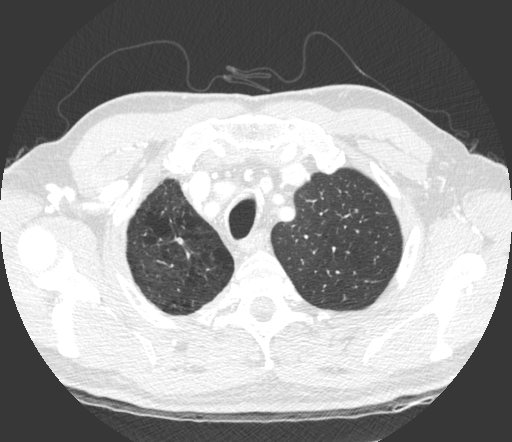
Chest CT, contrast-enhanced, six axial slices from top to bottom, lung window.
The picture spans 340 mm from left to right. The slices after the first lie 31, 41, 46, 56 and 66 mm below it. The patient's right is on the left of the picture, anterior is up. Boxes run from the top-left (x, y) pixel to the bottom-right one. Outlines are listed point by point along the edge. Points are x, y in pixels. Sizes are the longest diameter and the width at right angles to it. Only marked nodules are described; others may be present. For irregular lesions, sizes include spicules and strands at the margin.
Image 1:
No nodule is marked on this slice.
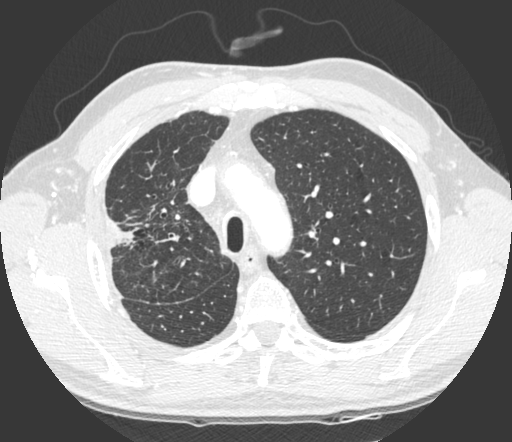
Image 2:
This slice shows a solid mass of about 31 x 19 mm in the right upper lobe. Its edge follows 106,214 104,221 104,238 111,260 110,250 123,238 131,237 132,234 131,232 122,233 117,225 108,218.
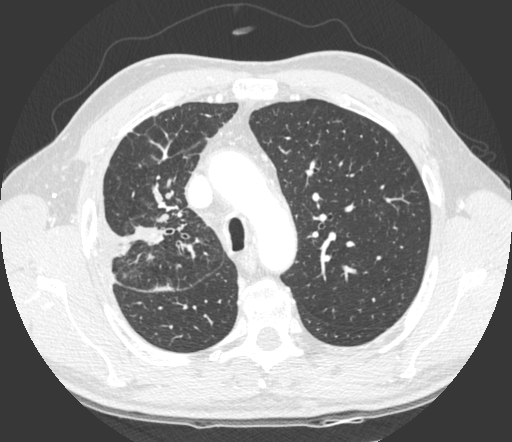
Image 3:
About 61 x 45 mm here. Its outline runs through 102,196 96,223 103,266 111,287 115,281 110,259 123,254 130,240 143,238 154,243 162,239 164,230 137,227 131,236 117,236 104,220.
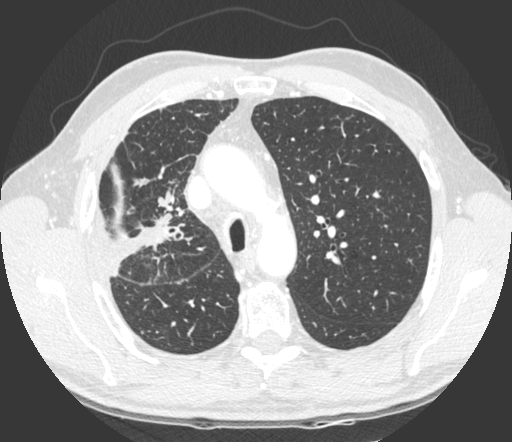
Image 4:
The mass measures about 65 x 53 mm here. Its bounding box is (97, 207) to (179, 291).
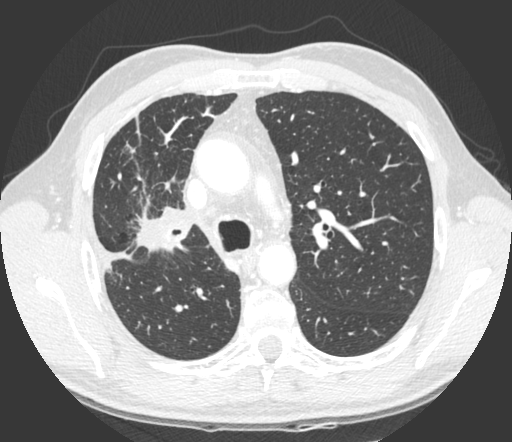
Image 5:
The mass measures about 45 x 28 mm here. Position: (137, 201) to (196, 250).
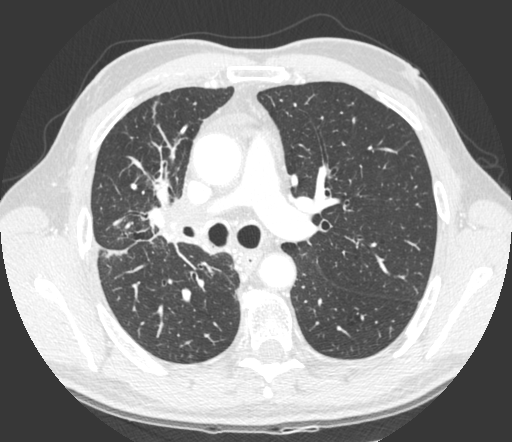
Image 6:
At this level it is about 30 x 27 mm. Position: (162, 198) to (204, 240).
Conclusion: Solid mass in the right upper lobe, up to 65 mm on these images.